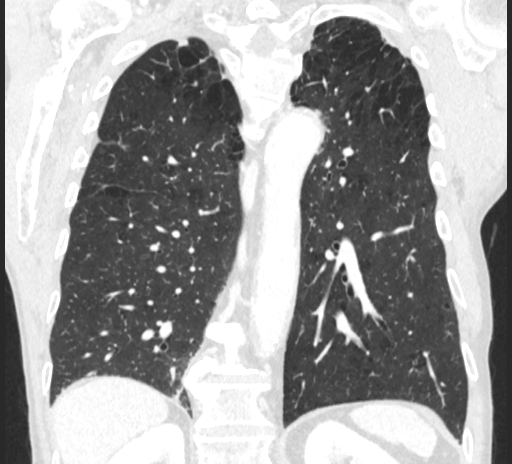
Thoracic CT with intravenous contrast, coronal reformat, lung window.
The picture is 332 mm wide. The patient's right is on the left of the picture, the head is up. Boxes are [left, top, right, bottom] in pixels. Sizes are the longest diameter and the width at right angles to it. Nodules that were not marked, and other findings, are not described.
- Findings: A solid nodule is seen in the right upper lobe; it measures about 6 mm on this plane.
- Position: Its bounding box is [177, 39, 187, 45].